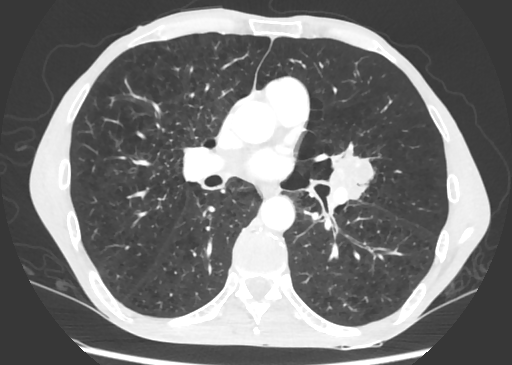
Thoracic CT, contrast-enhanced, axial slice through the mid lungs, lung window settings.
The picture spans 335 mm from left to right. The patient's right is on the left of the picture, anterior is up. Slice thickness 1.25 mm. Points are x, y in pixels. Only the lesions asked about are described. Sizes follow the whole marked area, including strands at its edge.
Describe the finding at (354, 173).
Solid mass in the mid zone of the left lung, about 48 by 31 mm.